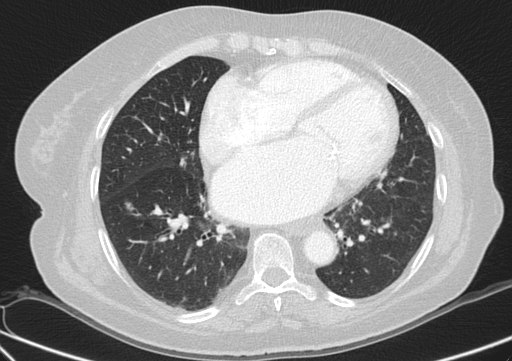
Thoracic CT, contrast-enhanced, whole-chest slice followed by magnified views.
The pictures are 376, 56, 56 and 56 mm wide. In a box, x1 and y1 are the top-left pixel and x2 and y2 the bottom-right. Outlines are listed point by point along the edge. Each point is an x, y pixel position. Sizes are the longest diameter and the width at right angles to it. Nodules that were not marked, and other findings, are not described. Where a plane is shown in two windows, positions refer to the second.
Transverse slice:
This slice shows three pulmonary nodules. (1) Part-solid pulmonary nodule, 8 x 6 mm, in the right lower lobe, surrounded by aerated lung, within x1=125 y1=202 x2=134 y2=211. (2) Solid pulmonary nodule, 6 mm, in the right lower lung, at (182, 162). (3) Pulmonary nodule, 3 mm, in the lower zone of the left lung, at (395, 233).
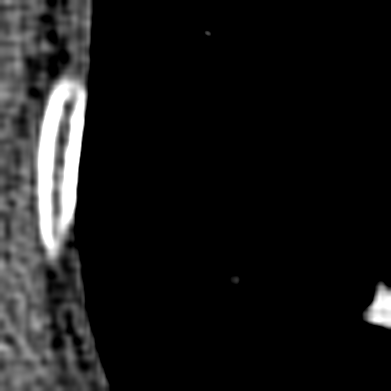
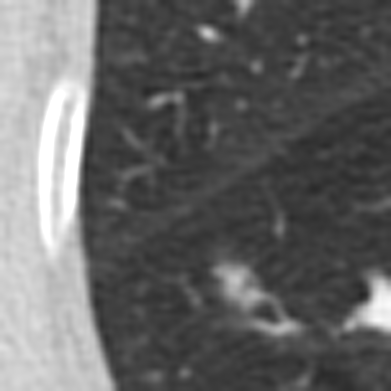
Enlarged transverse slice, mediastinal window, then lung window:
This slice shows a part-solid pulmonary nodule of about 8 x 6 mm in the right lower lobe, surrounded by aerated lung. It has both a ground-glass part and a denser solid part. Its edge follows 223,263 217,286 243,312 255,312 266,290 239,263.
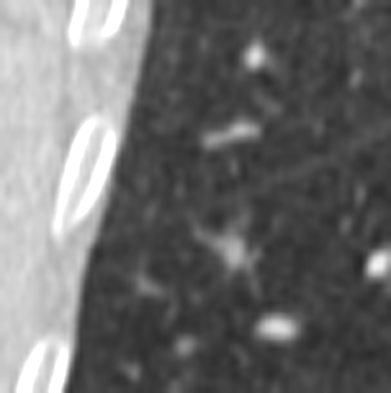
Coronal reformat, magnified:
A pulmonary nodule is seen in the right lower lobe; it measures about 5 mm on this plane. Location on the image: x1=220 y1=239 x2=251 y2=266.
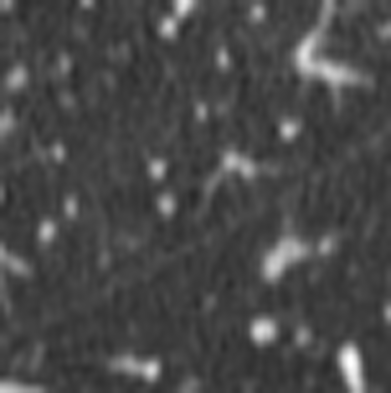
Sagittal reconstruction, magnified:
A pulmonary nodule is seen in the right lower lobe; it measures about 6 x 4 mm on this plane. Its edge follows 304,244 286,239 265,255 265,263 290,265 305,256.
IMPRESSION: These slices show multiple nodules in both lungs.